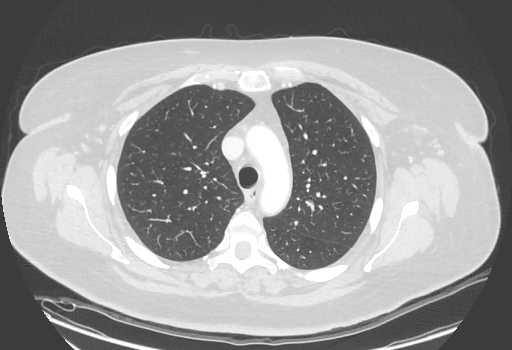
CT of the chest, axial image, lung window settings.
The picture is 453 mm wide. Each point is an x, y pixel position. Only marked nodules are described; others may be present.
{"findings": "A pulmonary nodule is seen in the left upper zone, posteriorly, surrounded by aerated lung; it measures about 5 mm on this slice.", "position": "(296, 223).", "impression": "Left upper zone: pulmonary nodule, 5 mm in average diameter."}